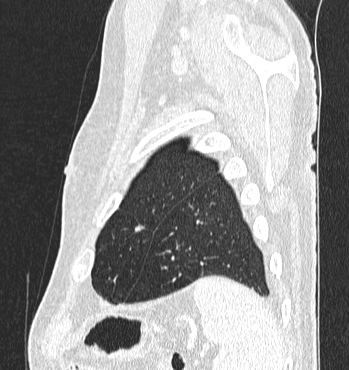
Chest CT, sagittal reformat, lung window settings.
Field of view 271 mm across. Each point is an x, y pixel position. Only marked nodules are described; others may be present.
{"findings": "There is a solid nodule in the lung, measuring about 6 mm.", "appearance": "It is of uniform soft-tissue density and hides the vessels within it.", "position": "(138, 229).", "impression": "6 mm solid nodule in the lung."}